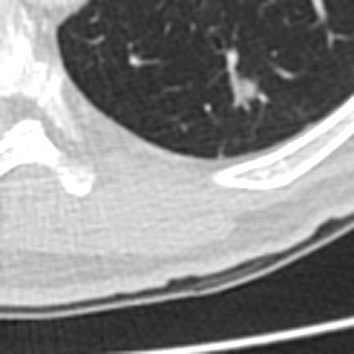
CT of the lungs, four magnified axial slices from top to bottom, lung window settings.
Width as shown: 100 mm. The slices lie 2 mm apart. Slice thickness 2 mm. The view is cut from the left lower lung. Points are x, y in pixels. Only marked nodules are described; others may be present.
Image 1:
Solid pulmonary nodule in the left lower lung, about 7 by 5 mm. It is larger on the slices below. It lies at (250, 91).
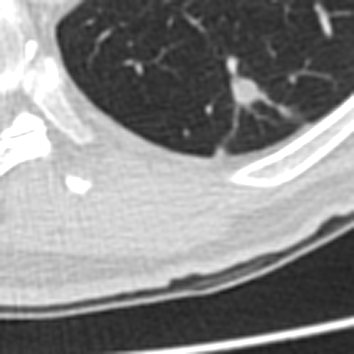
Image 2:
A solid pulmonary nodule is seen in the left lower zone, subpleural; it measures about 13 by 8 mm on this slice. It is of uniform soft-tissue density and hides the vessels within it.
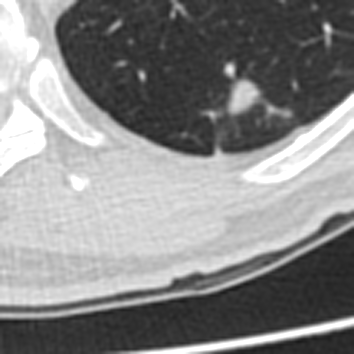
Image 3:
A solid pulmonary nodule is seen in the lower zone of the left lung, subpleural; it measures about 12 by 8 mm on this slice.
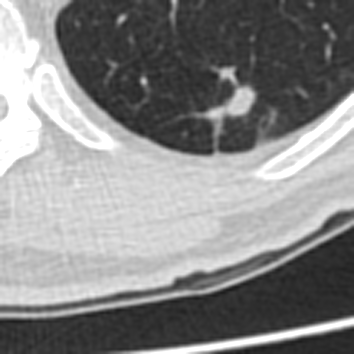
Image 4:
There is a solid pulmonary nodule in the left lower lung, close to the pleura, measuring about 16 by 7 mm.
IMPRESSION: Solid pulmonary nodule in the lower zone of the left lung, up to 16 mm on these images.